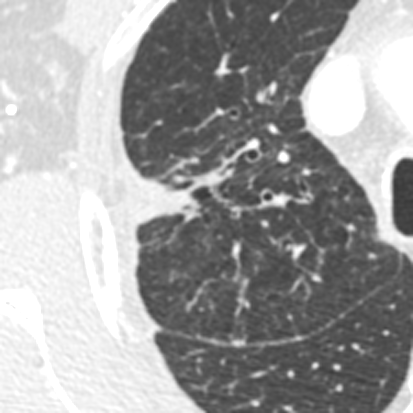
Chest CT, series of six enlarged axial images, cranial to caudal, lung window (level -600, width 1500 HU).
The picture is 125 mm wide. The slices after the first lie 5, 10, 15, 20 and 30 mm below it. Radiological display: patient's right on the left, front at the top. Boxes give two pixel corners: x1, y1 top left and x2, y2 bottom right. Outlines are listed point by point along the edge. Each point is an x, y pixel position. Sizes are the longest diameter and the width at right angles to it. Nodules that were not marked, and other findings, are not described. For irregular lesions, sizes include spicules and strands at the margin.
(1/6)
Solid mass in the lung, about 25 x 16 mm. Location on the image: x1=123 y1=154 x2=191 y2=222.
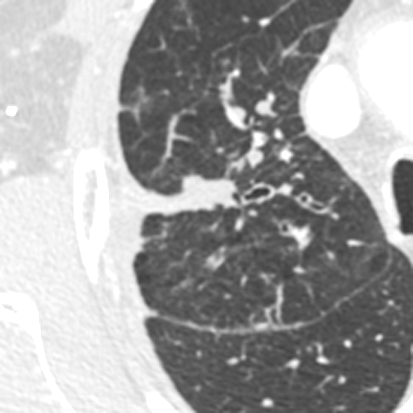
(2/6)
It measures about 51 x 37 mm on this slice. Outline: 119,148 121,260 127,285 145,314 131,273 133,253 140,248 140,218 152,210 233,203 233,186 187,178 181,195 162,198 131,179.
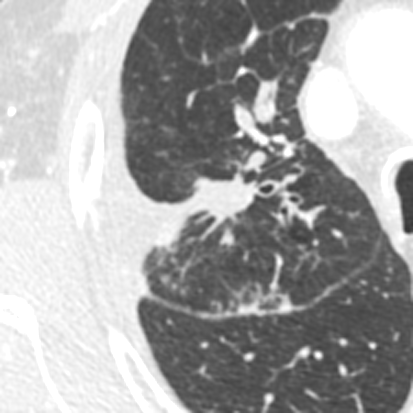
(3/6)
At this level it is about 62 x 44 mm. Its edge follows 117,93 110,183 141,295 140,262 150,245 169,244 186,213 207,208 220,221 256,190 239,177 201,180 183,204 150,202 122,161.
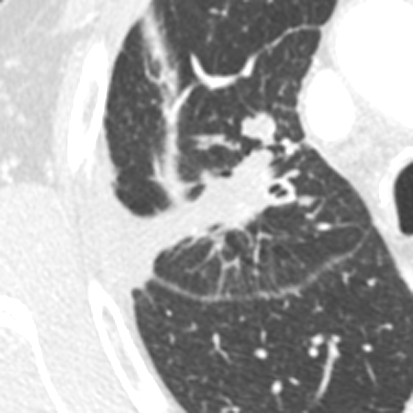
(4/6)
It measures about 60 x 51 mm on this slice. Its bounding box is x1=99 y1=139 x2=293 y2=290.
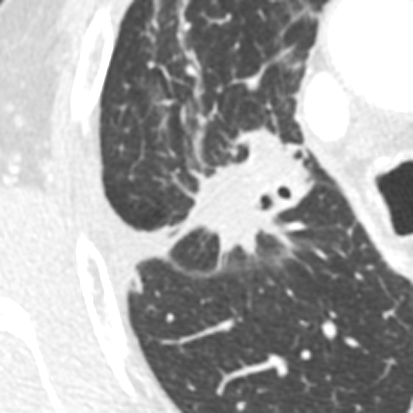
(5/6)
It measures about 44 x 30 mm on this slice. Its bounding box is x1=180 y1=130 x2=309 y2=252.
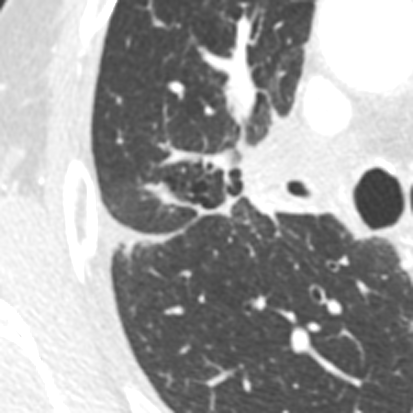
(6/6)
The mass measures about 37 x 32 mm here. Its bounding box is x1=240 y1=113 x2=357 y2=212.
Summary: Solid mass in the lung, up to 62 mm on these images.